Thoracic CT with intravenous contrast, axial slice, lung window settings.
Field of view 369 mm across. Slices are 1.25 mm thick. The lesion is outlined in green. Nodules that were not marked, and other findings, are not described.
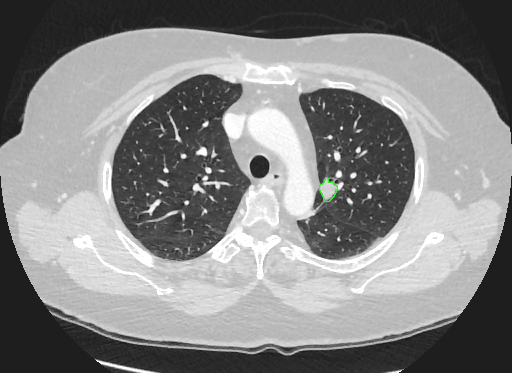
Findings: Solid nodule in the left upper lobe, about 16 by 12 mm.